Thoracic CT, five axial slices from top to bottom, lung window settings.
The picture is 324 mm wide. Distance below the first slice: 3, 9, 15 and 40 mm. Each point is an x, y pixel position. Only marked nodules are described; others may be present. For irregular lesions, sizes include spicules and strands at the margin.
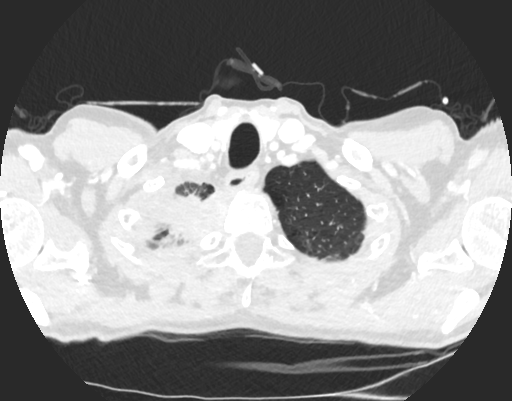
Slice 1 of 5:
Mass in the right upper lobe, about 5.4 x 3.0 cm. Position: (188, 218).
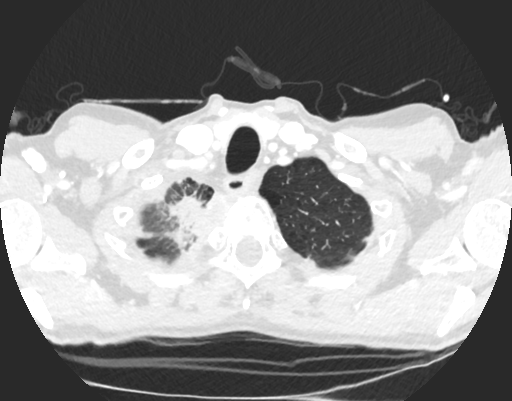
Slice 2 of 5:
About 6.8 x 4.7 cm here. It lies at (196, 223).
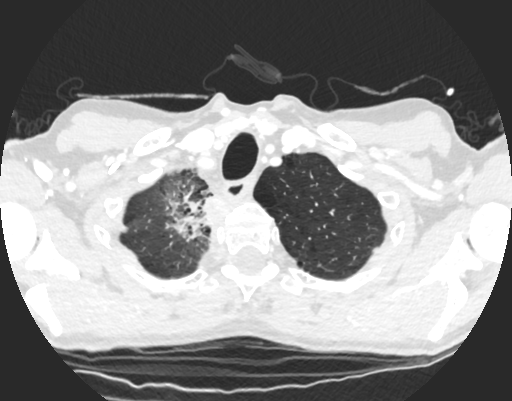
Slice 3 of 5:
At this level it is about 4.8 x 3.4 cm. Position: (216, 210).
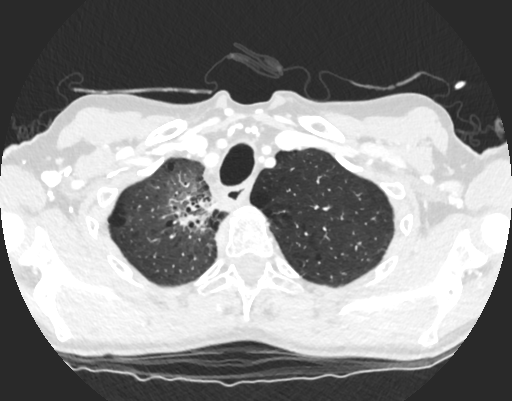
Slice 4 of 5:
It measures about 3.7 x 1.7 cm on this slice. Position: (222, 235).
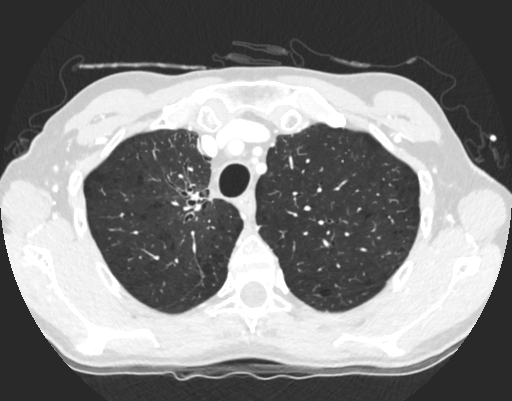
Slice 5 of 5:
No marked nodule on this slice.
Impression: Mass in the right upper lobe, up to 6.8 cm on these images.